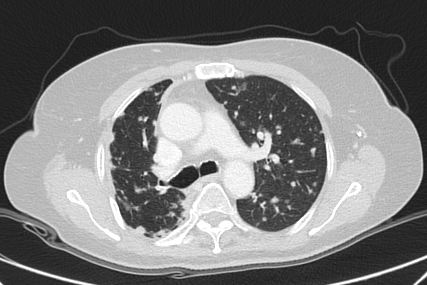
CT of the lungs with intravenous contrast, series of seven axial images, cranial to caudal, lung window settings.
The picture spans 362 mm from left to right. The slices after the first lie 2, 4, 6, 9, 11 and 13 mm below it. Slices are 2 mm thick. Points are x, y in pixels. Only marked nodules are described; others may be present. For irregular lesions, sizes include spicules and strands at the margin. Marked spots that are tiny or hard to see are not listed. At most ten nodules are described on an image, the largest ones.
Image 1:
This slice shows at least 12 nodules. (1) 4 mm nodule, anterior, at (226, 102). (2) Cluster of touching nodules or irregular nodule, 14 x 8 mm, in the left lung, anterior, peripheral, at (241, 89). (3) 6 x 3 mm nodule in the left lung, at (242, 122). (4) 8 x 5 mm cluster of touching nodules or irregular nodule in the left upper lung, posterior, at (254, 194). (5) 5 mm nodule in the left lung, posteriorly, peripheral, at (264, 219). (6) 8 x 6 mm nodule in the left lung, posteriorly, surrounded by aerated lung, at (275, 200). (7) 4 mm nodule in the left lung, posteriorly, at (287, 201). (8) Nodule, 5 mm, in the left lung, away from the chest wall, at (293, 184). (9) Irregular nodule or cluster of touching nodules, 8 x 6 mm, in the left mid zone, at (313, 150). (10) Nodule, 4 mm, in the left lung, close to the pleura, at (315, 184).
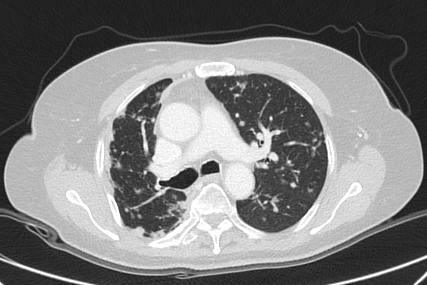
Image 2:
At least ten nodules are seen on this slice. (1) 11 x 8 mm irregular nodule or cluster of touching nodules in the left lung, anterior, at (243, 85). (2) Nodule, 5 mm, in the left lung, at (242, 123). (3) 4 mm nodule in the left lung, posterior, at (264, 219). (4) 3 mm nodule in the left lung, anteriorly, peripheral, at (265, 85). (5) Nodule, 6 mm, in the left lung, posterior, at (275, 199). (6) 3 mm nodule in the left lung, at (277, 170). (7) 4 mm nodule in the left lung, at (283, 168). (8) 6 mm nodule in the left lung, away from the chest wall, at (293, 185). (9) Nodule, 5 x 3 mm, in the left mid lung, anteriorly, at (307, 124). (10) Solid nodule, 5 mm, in the left mid zone, posterior, at (309, 190).
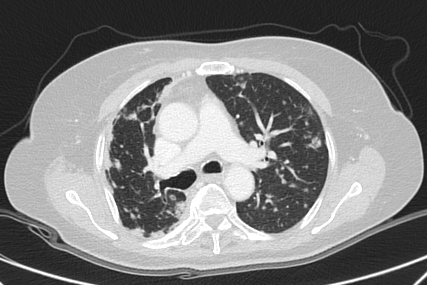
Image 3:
Numerous pulmonary nodules are seen on this slice. (1) Irregular nodule or cluster of touching nodules, 12 x 7 mm, in the left lung, anteriorly, at (243, 85). (2) Nodule, 4 mm, in the left lung, at (241, 124). (3) Nodule, 3 mm, in the left lung, anteriorly, at (284, 103). (4) Nodule, 6 x 4 mm, in the left lung, surrounded by aerated lung, at (293, 185). (5) Irregular nodule or cluster of touching nodules, 7 x 4 mm, in the left lung, surrounded by aerated lung, at (306, 167). (6) 4 mm solid nodule in the left mid lung, posterior, at (306, 190). (7) Nodule, 4 mm, in the left mid zone, anterior, at (306, 123). (8) 6 mm irregular nodule or cluster of touching nodules in the mid zone of the left lung, at (310, 136). (9) 6 x 4 mm cluster of touching nodules or irregular nodule in the left mid zone, anteriorly, at (310, 112). (10) 10 x 8 mm cluster of touching nodules or irregular nodule in the mid zone of the left lung, at (315, 140).
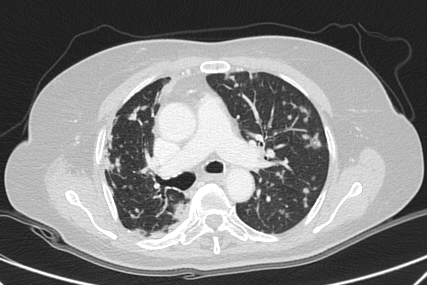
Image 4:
Numerous pulmonary nodules are seen on this slice. (1) 9 x 7 mm cluster of touching nodules or irregular nodule, anteriorly, in contact with the chest wall pleura, at (231, 77). (2) 6 x 4 mm nodule in the left mid lung, anteriorly, at (251, 77). (3) 11 x 10 mm irregular nodule or cluster of touching nodules in the left lung, away from the chest wall, at (278, 174). (4) 6 mm nodule in the mid zone of the left lung, posterior, at (284, 210). (5) 5 mm nodule in the left lung, anteriorly, at (290, 117). (6) 8 x 4 mm nodule in the left mid lung, anteriorly, at (302, 110). (7) 5 mm nodule in the mid zone of the left lung, anteriorly, at (306, 120). (8) 6 mm solid nodule in the left mid zone, posteriorly, at (306, 191). (9) 8 x 4 mm irregular nodule or cluster of touching nodules in the left mid zone, posterior, at (305, 200). (10) 20 x 17 mm irregular nodule or cluster of touching nodules in the left mid zone, peripheral, at (315, 142).
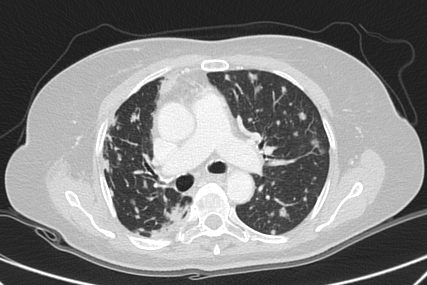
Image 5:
This slice shows many nodules. (1) 7 x 4 mm nodule, anteriorly, at (227, 77). (2) Nodule, 5 mm, in the left mid lung, at (250, 120). (3) Cluster of touching nodules or irregular nodule, 8 x 6 mm, in the left mid lung, anterior, in contact with the chest wall pleura, at (253, 77). (4) Nodule, 7 x 5 mm, in the mid zone of the left lung, anteriorly, away from the chest wall, at (258, 89). (5) Nodule, 5 mm, in the left mid zone, posterior, against the costal pleura, at (273, 232). (6) Nodule, 5 mm, in the left mid zone, anteriorly, at (284, 90). (7) Nodule, 10 x 9 mm, in the left mid lung, posteriorly, subpleural, at (283, 212). (8) 7 mm nodule in the left mid zone, anteriorly, at (302, 115). (9) Irregular nodule or cluster of touching nodules, 10 x 7 mm, in the left mid lung, at (315, 142). (10) 6 x 4 mm nodule in the left mid lung, at (322, 152).
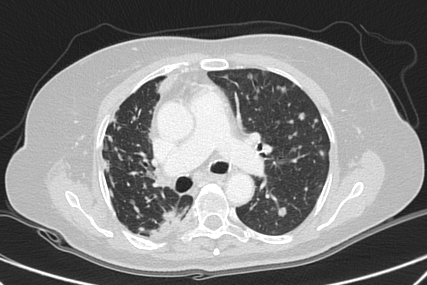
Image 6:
At least 11 nodules are seen on this slice. (1) Nodule, 6 mm, in the left mid lung, anteriorly, at (250, 76). (2) Nodule, 3 mm, in the mid zone of the left lung, at (250, 119). (3) 11 x 5 mm irregular nodule or cluster of touching nodules in the left mid zone, anteriorly, surrounded by aerated lung, at (255, 98). (4) Cluster of touching nodules or irregular nodule, 8 mm, in the left mid zone, anterior, subpleural, at (284, 89). (5) Nodule, 8 mm, in the mid zone of the left lung, posteriorly, peripheral, at (282, 213). (6) 4 mm nodule in the left mid lung, surrounded by aerated lung, at (292, 121). (7) 9 x 5 mm irregular nodule or cluster of touching nodules in the mid zone of the left lung, surrounded by aerated lung, at (295, 134). (8) 10 x 4 mm irregular nodule or cluster of touching nodules in the left mid zone, surrounded by aerated lung, at (300, 147). (9) 7 mm nodule in the mid zone of the left lung, anterior, at (302, 116). (10) 8 x 4 mm cluster of touching nodules or irregular nodule in the mid zone of the left lung, subpleural, at (316, 120).
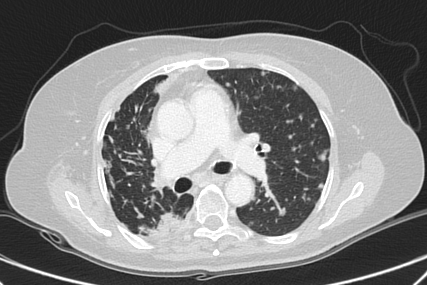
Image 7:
Numerous pulmonary nodules are seen on this slice. (1) Nodule, 4 mm, anteriorly, at (228, 84). (2) 4 mm nodule in the left mid lung, posteriorly, at (250, 224). (3) 4 mm nodule in the left mid zone, anteriorly, against the costal pleura, at (263, 74). (4) Nodule, 7 x 5 mm, in the left mid lung, posteriorly, at (283, 213). (5) Nodule, 6 x 3 mm, in the mid zone of the left lung, away from the chest wall, at (288, 122). (6) 4 mm nodule in the left mid lung, at (290, 137). (7) 4 mm nodule in the left mid zone, at (294, 149). (8) Nodule, 5 mm, in the mid zone of the left lung, anterior, at (301, 118). (9) Nodule, 4 mm, in the left mid lung, at (321, 186). (10) 10 x 7 mm irregular nodule or cluster of touching nodules in the left mid zone, at (322, 157).
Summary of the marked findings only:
These slices show multiple nodules.